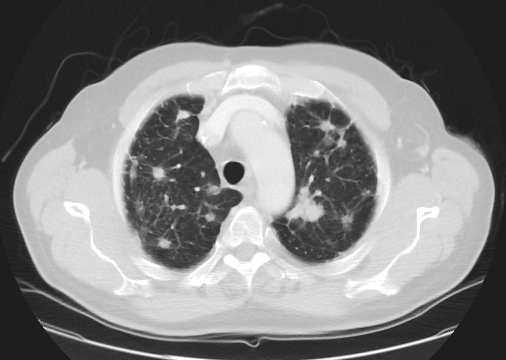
CT of the lungs with intravenous contrast, axial slice at the level of the upper lung zones, lung window (level -450, width 1500 HU).
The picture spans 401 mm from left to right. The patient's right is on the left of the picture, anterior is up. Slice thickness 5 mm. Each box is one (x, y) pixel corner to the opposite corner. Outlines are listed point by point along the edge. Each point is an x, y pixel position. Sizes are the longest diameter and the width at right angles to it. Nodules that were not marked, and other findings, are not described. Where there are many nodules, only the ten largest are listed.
There are 12 pulmonary lesions on this slice. (1) Pulmonary nodule, 1.9 x 0.7 cm, in the right upper lung, close to the pleura, within (129, 159) to (137, 182). (2) 1.2 x 0.7 cm pulmonary nodule in the right upper lung, in contact with the chest wall pleura, within (135, 199) to (144, 214). (3) Pulmonary nodule, 1.1 x 1.0 cm, in the upper zone of the right lung, away from the chest wall, within (152, 167) to (164, 180). (4) Pulmonary nodule, 1.6 x 1.0 cm, in the right upper lung, posterior, close to the pleura, outline 155,244 163,249 168,249 174,242 171,242 167,239 162,238. (5) Pulmonary nodule, 1.2 x 0.7 cm, in the right upper zone, anteriorly, within (177, 111) to (189, 122). (6) 0.9 x 0.8 cm pulmonary nodule in the right upper lung, within (205, 212) to (216, 222). (7) Pulmonary nodule, 1.1 x 0.8 cm, in the right upper zone, within (207, 186) to (219, 197). (8) 3.2 x 2.8 cm mass in the upper zone of the left lung, outline 323,207 320,203 317,203 314,200 309,188 305,188 301,191 298,202 295,206 285,214 285,218 288,220 300,218 303,220 314,221 321,217. (9) Pulmonary nodule, 2.7 x 2.1 cm, in the left upper zone, anterior, close to the pleura, outline 320,123 319,126 324,132 324,143 328,145 333,145 335,143 337,146 345,146 346,145 346,142 344,140 346,128 344,126 339,127 327,120. (10) 0.9 x 0.8 cm pulmonary nodule in the left upper lung, posteriorly, within (342, 217) to (352, 226).